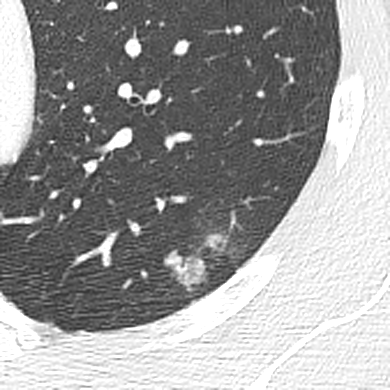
CT of the lungs, eight enlarged axial slices from top to bottom, lung window settings.
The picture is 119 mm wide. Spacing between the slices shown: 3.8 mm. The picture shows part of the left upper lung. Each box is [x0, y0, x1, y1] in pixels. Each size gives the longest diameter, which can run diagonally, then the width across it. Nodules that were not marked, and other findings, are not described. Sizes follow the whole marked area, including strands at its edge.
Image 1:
A mass is seen in the upper zone of the left lung; it measures about 21 by 14 mm on this slice. This slice passes near its upper edge. Its bounding box is [164, 234, 230, 290].
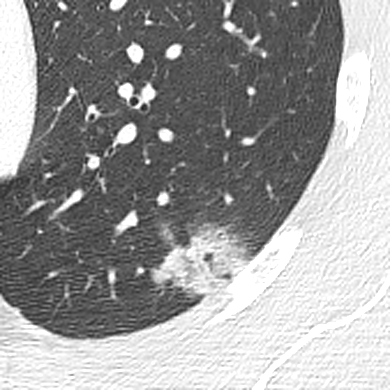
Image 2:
About 32 by 23 mm here. Its bounding box is [152, 224, 255, 297].
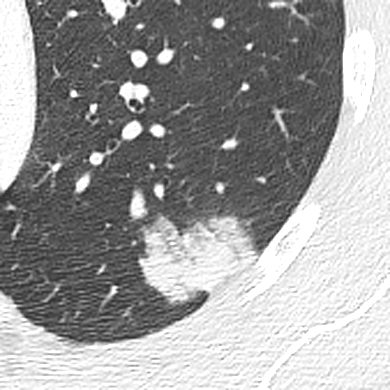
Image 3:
The mass measures about 37 by 33 mm here. Location on the image: [141, 208, 260, 304].
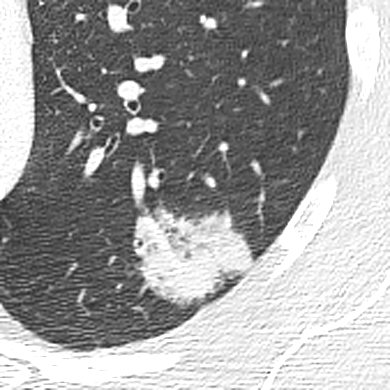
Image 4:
It measures about 41 by 33 mm on this slice. Its bounding box is [127, 208, 255, 308].
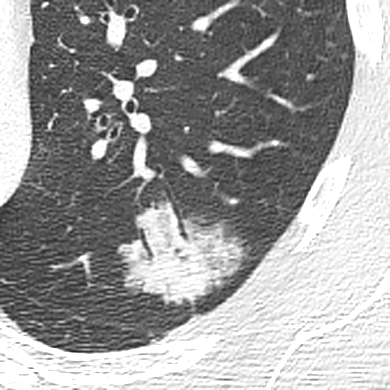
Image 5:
About 40 by 32 mm here. Location on the image: [115, 201, 244, 304].
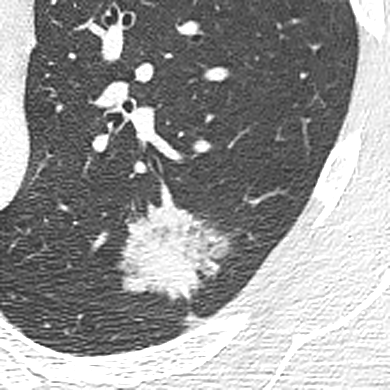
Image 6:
It measures about 38 by 34 mm on this slice. It lies within [117, 185, 234, 304].
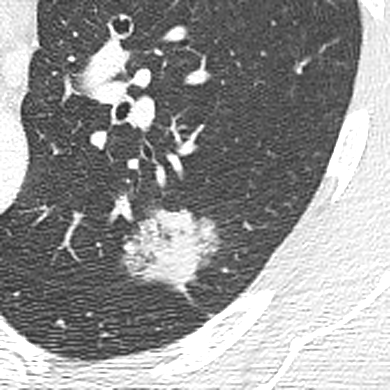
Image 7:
About 33 by 26 mm here. Location on the image: [118, 205, 221, 292].
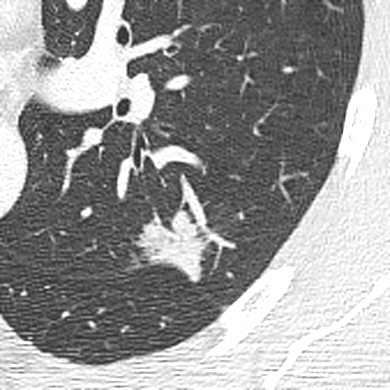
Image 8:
At this level it is about 26 by 20 mm. It is larger on the slices above. Position: [129, 210, 207, 287].
Conclusion: Mass in the left upper zone, up to 41 mm on these images.